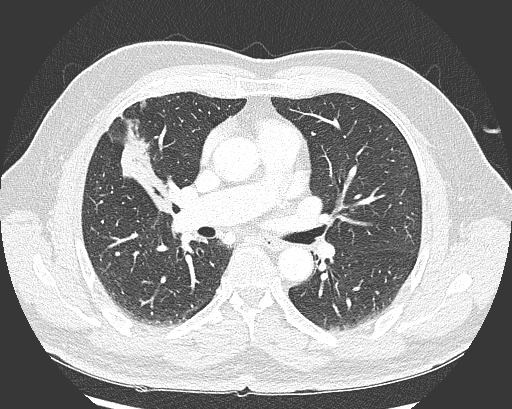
CT of the chest, contrast-enhanced, an overview slice, then enlarged views.
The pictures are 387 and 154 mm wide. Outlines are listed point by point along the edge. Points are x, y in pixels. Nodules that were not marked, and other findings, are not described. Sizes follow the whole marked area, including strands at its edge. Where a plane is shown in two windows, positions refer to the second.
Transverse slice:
A solid mass is seen in the right mid zone; it measures about 75 by 28 mm on this slice. Its edge follows 129,125 130,142 121,160 123,175 135,177 160,210 172,214 166,185 144,160 147,154 141,154 148,144 131,139 135,138.
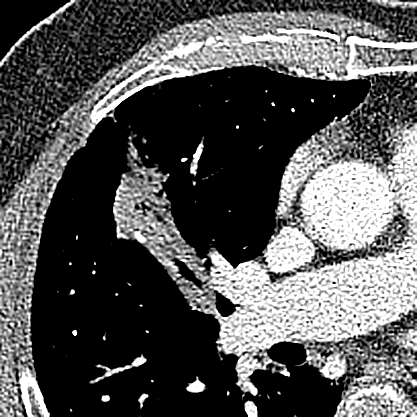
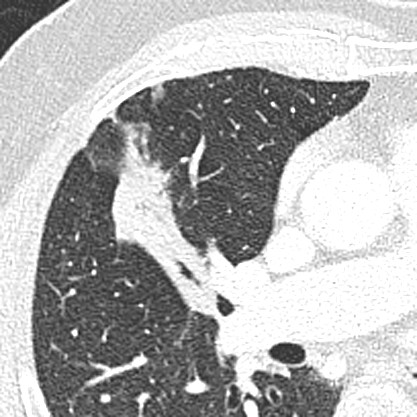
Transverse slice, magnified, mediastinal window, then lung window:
It measures about 75 by 28 mm on this slice. Its edge follows 129,136 131,170 112,208 117,238 141,242 192,309 217,318 205,258 161,207 166,194 155,195 168,174 135,164.
Impression: Solid mass in the right mid zone, up to 75 mm on these images.